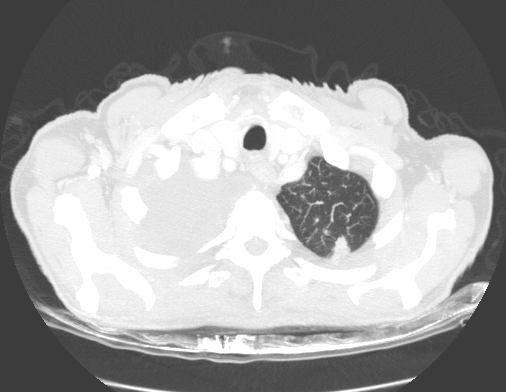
CT of the lungs with intravenous contrast, axial MIP over 9 mm, lung window settings.
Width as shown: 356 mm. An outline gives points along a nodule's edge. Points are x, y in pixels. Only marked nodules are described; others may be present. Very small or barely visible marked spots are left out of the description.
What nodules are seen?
This projection shows at least two nodules. (1) 4 mm solid nodule in the left lung, posteriorly, at (325, 231). (2) 24 x 15 mm solid nodule in the left lung, posterior, outline 342,235 335,243 335,246 331,249 332,254 325,257 326,263 330,266 338,267 343,259 348,256 350,252 350,248 347,246 348,242 346,237.